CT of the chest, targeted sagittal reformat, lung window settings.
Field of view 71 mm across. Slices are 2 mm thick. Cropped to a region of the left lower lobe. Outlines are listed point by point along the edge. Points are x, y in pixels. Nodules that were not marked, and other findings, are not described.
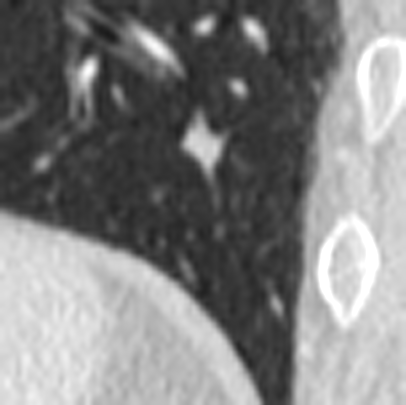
There is a solid nodule in the left lower lobe, measuring about 0.8 x 0.6 cm. Outline: 185,136 188,156 201,164 217,163 228,149 227,138 219,131.